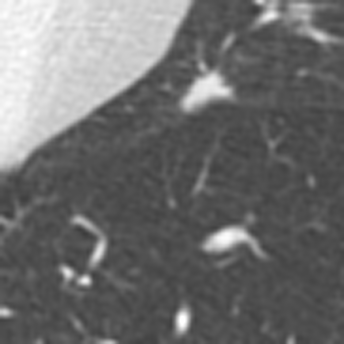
CT of the lungs, axial image, magnified, lung window (level -600, width 1600 HU).
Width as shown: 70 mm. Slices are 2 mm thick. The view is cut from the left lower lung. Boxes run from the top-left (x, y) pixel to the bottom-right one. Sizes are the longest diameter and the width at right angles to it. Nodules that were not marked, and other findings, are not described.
FINDINGS: Solid nodule in the left lower lung, about 9 x 6 mm. Position: (189, 76) to (230, 101).